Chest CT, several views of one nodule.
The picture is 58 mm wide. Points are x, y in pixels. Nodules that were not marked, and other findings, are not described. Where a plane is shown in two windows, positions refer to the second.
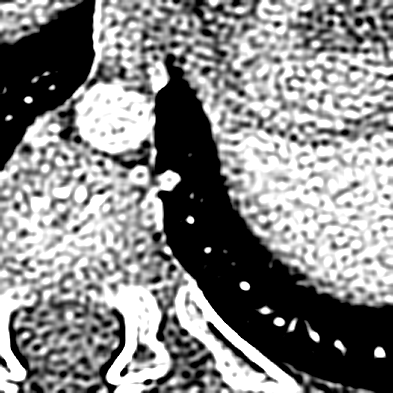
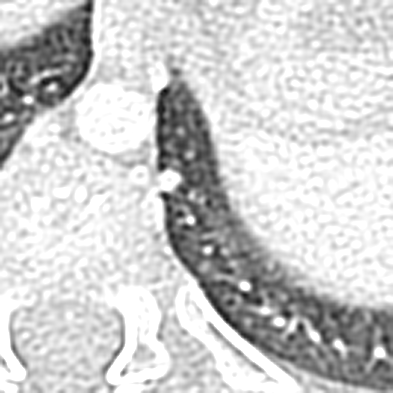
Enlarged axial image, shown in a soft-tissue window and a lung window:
Nodule in the lung, about 4 mm. Location on the image: (167, 183).
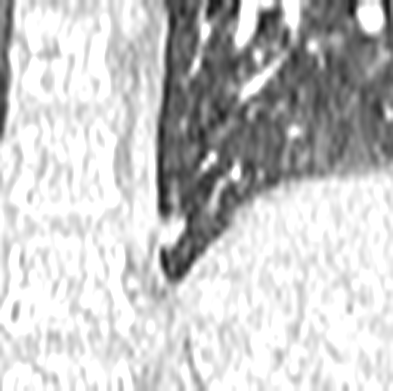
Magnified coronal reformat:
About 4 mm here. Location on the image: (170, 234).
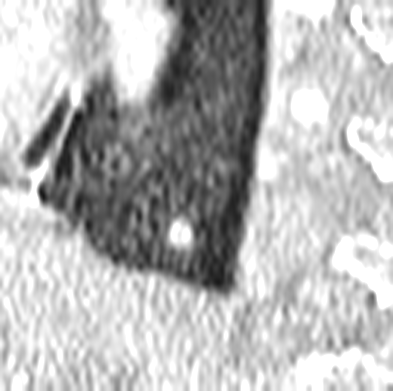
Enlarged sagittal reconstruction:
About 4 mm here. Position: (182, 232).
Impression: Nodule in the lung. It has a volume of about 31 mm³ and a craniocaudal extent of 4 mm.